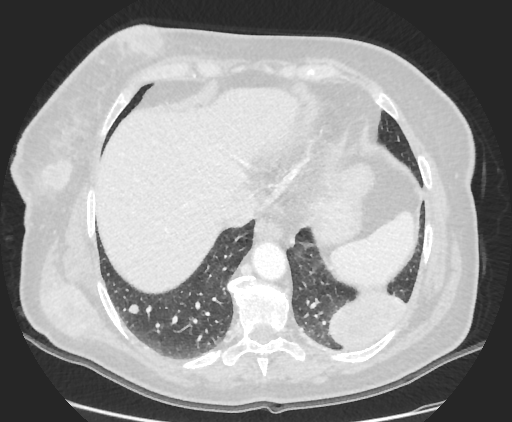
CT of the chest with intravenous contrast, axial slice, lung window.
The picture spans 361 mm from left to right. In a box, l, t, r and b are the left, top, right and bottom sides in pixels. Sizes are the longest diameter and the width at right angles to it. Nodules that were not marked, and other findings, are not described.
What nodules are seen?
There are two pulmonary lesions on this slice. (1) Nodule, 0.8 x 0.7 cm, in the right lower lung, posteriorly, subpleural, within l=129, t=304, r=138, b=313. (2) 5.9 x 3.4 cm solid mass in the left lower lobe, posterior, within l=329, t=292, r=407, b=346.